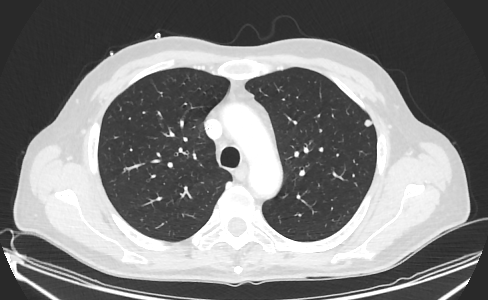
CT of the chest, whole-chest slice followed by magnified views.
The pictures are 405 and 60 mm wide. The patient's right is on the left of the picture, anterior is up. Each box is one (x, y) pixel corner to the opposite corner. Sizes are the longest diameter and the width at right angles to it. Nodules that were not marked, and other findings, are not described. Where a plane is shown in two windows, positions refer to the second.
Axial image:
Solid nodule in the upper zone of the left lung, abutting the pleura, about 7 mm. Its bounding box is (365, 120) to (373, 126).
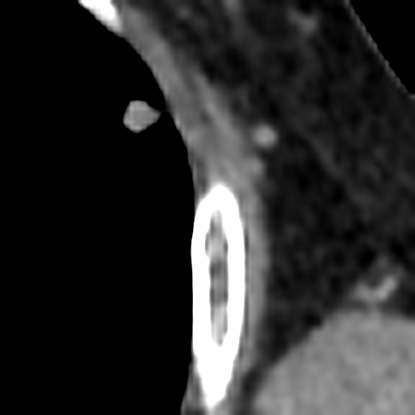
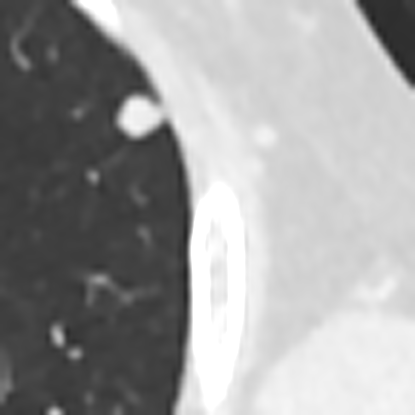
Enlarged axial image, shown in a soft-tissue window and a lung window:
This slice shows a solid nodule of about 7 mm in the lung, against the costal pleura. Its bounding box is (121, 98) to (170, 137).
Summary: Solid nodule in the left upper zone. It has a volume of about 140 mm³ and a craniocaudal extent of 6 mm.